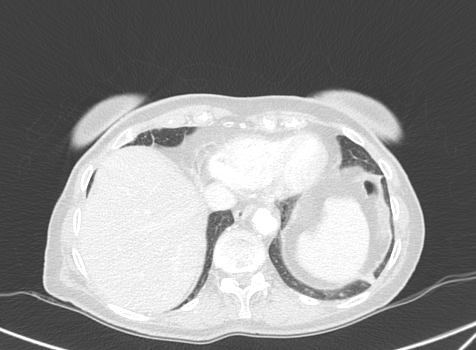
Thoracic CT with intravenous contrast, transverse slice, lung window settings.
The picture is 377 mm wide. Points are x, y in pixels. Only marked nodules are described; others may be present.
Findings: There is a lung nodule in the left basal zone, posteriorly, against the costal pleura, measuring about 4 mm. It lies at (341, 294).
IMPRESSION: Lung nodule in the left basal lung, mean diameter 4 mm.